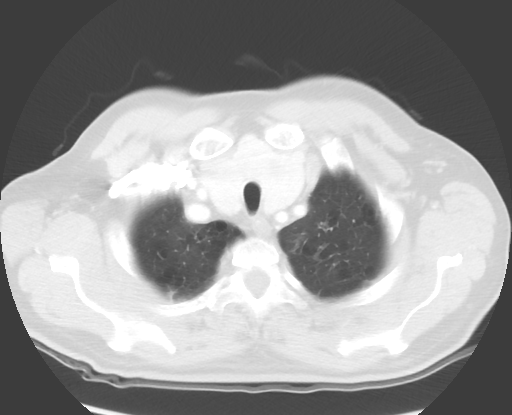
CT of the chest, contrast-enhanced, six axial slices from top to bottom, lung window (level -600, width 1600 HU).
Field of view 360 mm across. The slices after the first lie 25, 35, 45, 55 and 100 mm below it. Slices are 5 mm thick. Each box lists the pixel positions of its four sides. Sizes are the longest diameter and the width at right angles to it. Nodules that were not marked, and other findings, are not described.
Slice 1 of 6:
No nodule is recorded at this level.
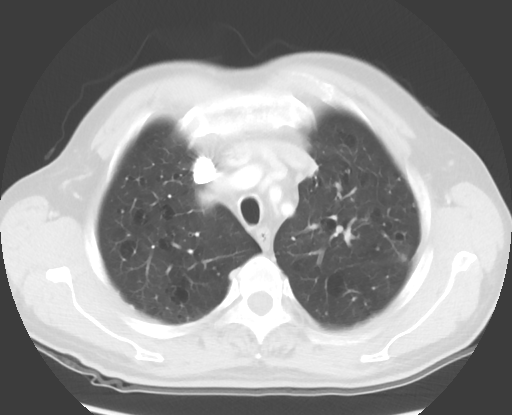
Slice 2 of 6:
This slice shows a solid pulmonary nodule of about 7 x 5 mm in the upper zone of the left lung. Its bounding box is left=400, top=253, right=406, bottom=262.
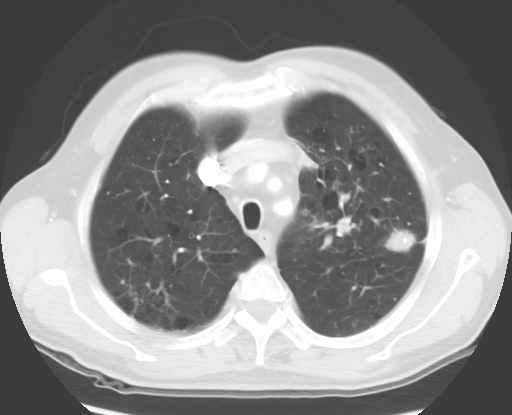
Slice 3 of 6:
Solid pulmonary nodule in the upper zone of the left lung, peripheral, about 22 x 18 mm. It is of uniform soft-tissue density and hides the vessels within it. Its bounding box is left=386, top=229, right=417, bottom=251.
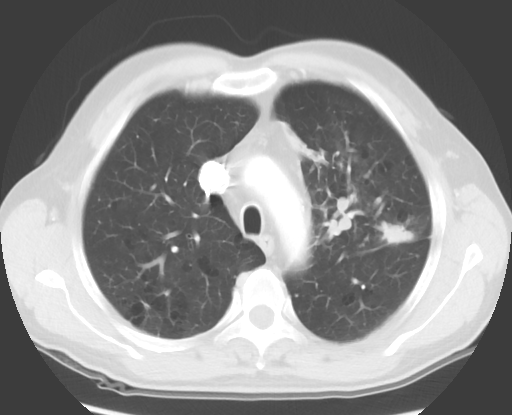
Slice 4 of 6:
A solid pulmonary nodule is seen in the upper zone of the left lung, peripheral; it measures about 29 x 16 mm on this slice. It lies within left=380, top=221, right=416, bottom=244.
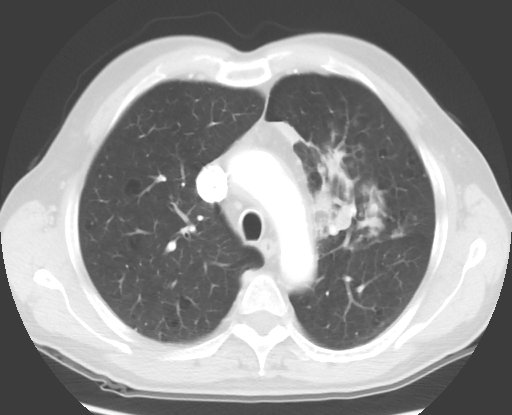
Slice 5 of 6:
Solid pulmonary nodule in the left upper lung, about 10 x 9 mm. Location on the image: left=391, top=226, right=405, bottom=237.
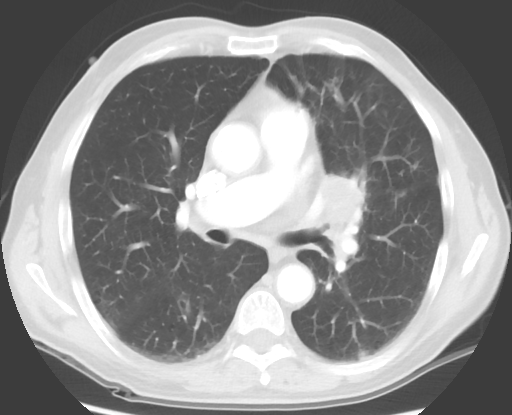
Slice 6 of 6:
This slice shows a pulmonary nodule of about 10 x 10 mm in the mid zone of the left lung, posteriorly, abutting the pleura. It lies within left=358, top=346, right=369, bottom=358.
Impression: These slices show two nodules in the left lung.